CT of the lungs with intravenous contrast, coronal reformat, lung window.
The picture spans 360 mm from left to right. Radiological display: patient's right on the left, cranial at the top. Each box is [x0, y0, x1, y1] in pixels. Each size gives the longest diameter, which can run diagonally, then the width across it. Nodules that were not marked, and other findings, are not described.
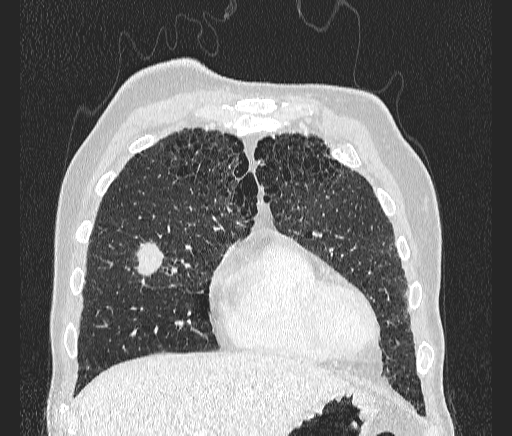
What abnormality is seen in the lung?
There is a solid mass in the right lung, measuring about 24 x 20 mm.
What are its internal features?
It is of uniform soft-tissue density and hides the vessels within it.
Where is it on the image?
Position: [136, 244, 163, 275].